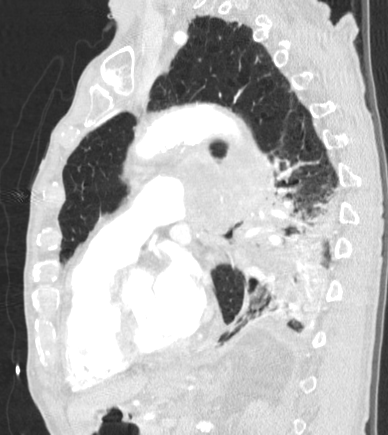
CT of the chest, sagittal reformatted image, lung window (level -500, width 1500 HU).
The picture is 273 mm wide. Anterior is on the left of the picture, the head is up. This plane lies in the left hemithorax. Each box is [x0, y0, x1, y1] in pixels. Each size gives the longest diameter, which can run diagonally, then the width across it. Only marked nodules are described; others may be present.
{"findings": "Solid mass in the left lung, about 6.7 x 4.2 cm.", "position": "It lies within [179, 176, 272, 225].", "impression": "Solid mass in the left lung, 6.7 cm. A lung mass over 3 cm is treated as cancer until proven otherwise and usually needs PET/CT and tissue sampling."}